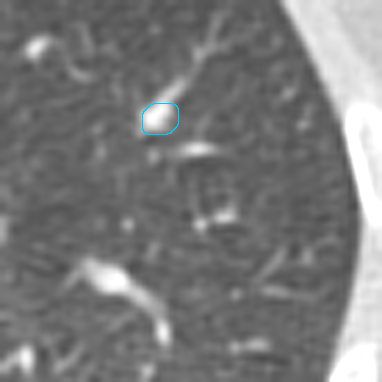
CT of the chest, targeted transverse slice, lung window.
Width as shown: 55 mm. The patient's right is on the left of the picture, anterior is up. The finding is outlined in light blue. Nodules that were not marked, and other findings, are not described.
FINDINGS: A nodule is seen in the lung, away from the chest wall; it measures about 6 x 4 mm on this slice.